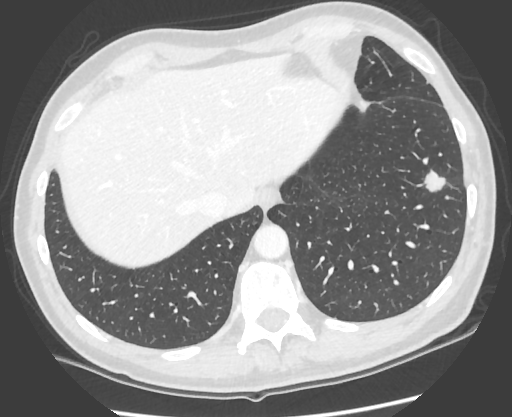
Thoracic CT, contrast-enhanced, transverse slice at the level of the lower lung zones, lung window (level -600, width 1600 HU).
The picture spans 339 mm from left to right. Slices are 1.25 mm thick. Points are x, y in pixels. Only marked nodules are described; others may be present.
Findings: A solid nodule is seen in the left lower zone; it measures about 12 x 11 mm on this slice. Location on the image: (434, 182).